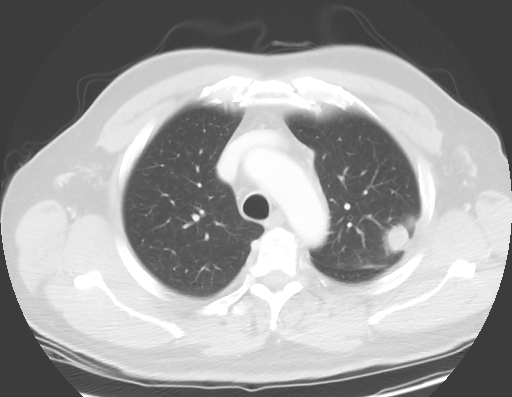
CT of the lungs with intravenous contrast, axial image, lung window.
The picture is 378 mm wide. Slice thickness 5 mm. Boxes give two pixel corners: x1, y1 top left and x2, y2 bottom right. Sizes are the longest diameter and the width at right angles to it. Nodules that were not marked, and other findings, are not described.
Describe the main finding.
This slice shows a solid lung mass of about 36 by 20 mm in the left lung.
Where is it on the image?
Location on the image: x1=383 y1=215 x2=417 y2=256.